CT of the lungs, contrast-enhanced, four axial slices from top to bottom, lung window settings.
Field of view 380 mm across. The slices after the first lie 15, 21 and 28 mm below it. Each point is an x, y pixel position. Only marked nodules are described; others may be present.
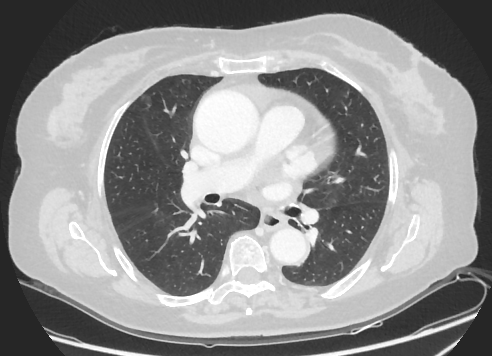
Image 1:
No marked nodule on this slice.
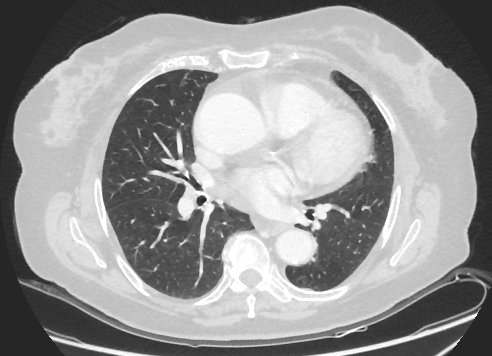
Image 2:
No nodule is marked on this slice.
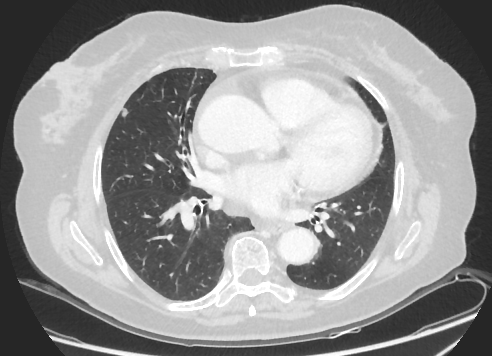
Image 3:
Solid nodule in the right lung, anteriorly, abutting the pleura, about 7 x 4 mm. It lies at (126, 112).
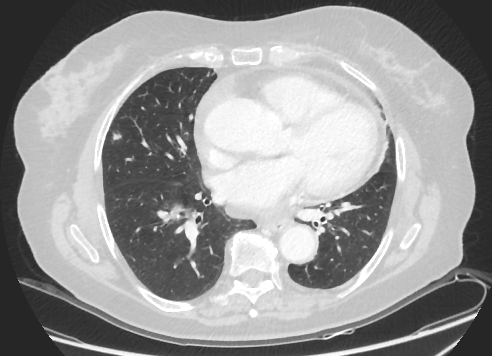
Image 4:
There is a solid nodule in the right lung, measuring about 8 x 6 mm. It is larger on the slices below. It lies at (116, 136).
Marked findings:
These slices show two nodules in the right lung.